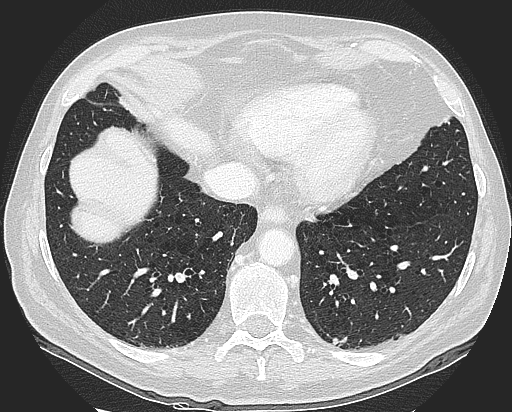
Chest CT, contrast-enhanced, transverse slice, lung window (level -500, width 1500 HU).
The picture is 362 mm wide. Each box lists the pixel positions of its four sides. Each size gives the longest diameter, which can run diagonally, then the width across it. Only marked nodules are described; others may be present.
A solid lung nodule is seen in the lower zone of the left lung, posteriorly; it measures about 1.0 x 0.6 cm on this slice. Position: left=333, top=337, right=346, bottom=345.